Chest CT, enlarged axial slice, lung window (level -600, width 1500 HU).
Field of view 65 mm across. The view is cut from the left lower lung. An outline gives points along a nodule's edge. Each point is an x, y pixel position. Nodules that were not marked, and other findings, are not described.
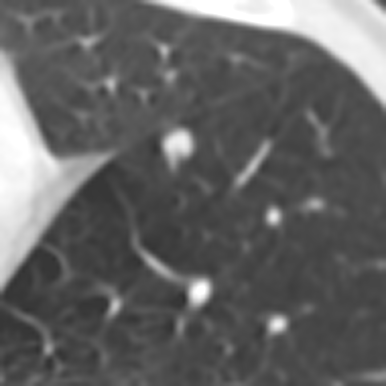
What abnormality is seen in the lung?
Lung nodule in the lower zone of the left lung, away from the chest wall, about 6 mm.
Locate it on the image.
Outline: (188, 130) (168, 138) (168, 161) (178, 164) (192, 158) (194, 136).